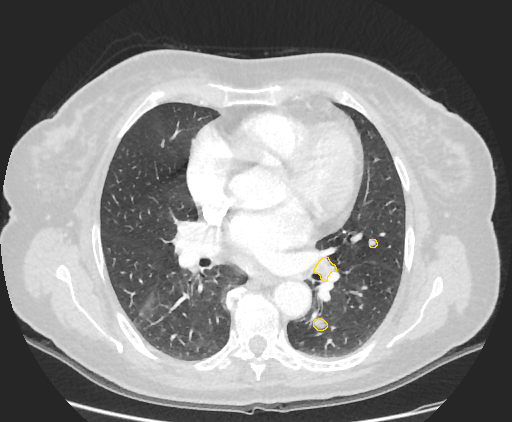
Thoracic CT with intravenous contrast, axial image, lung window settings.
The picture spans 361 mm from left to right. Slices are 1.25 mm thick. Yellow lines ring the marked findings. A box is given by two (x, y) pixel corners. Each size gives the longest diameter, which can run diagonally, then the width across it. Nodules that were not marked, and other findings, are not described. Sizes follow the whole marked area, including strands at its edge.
On this image: At least three nodules are seen on this slice. (1) Lung nodule, 0.9 x 0.7 cm, in the mid zone of the left lung, posteriorly, within (314, 319)-(326, 329). (2) Cluster of touching nodules or irregular nodule, 1.6 x 1.5 cm, in the left lung, within (314, 258)-(335, 280). (3) 0.5 x 0.5 cm lung nodule in the left mid zone, surrounded by aerated lung, within (370, 240)-(376, 246).
Impression: Multiple pulmonary nodules in the left lung, up to 1.6 cm here.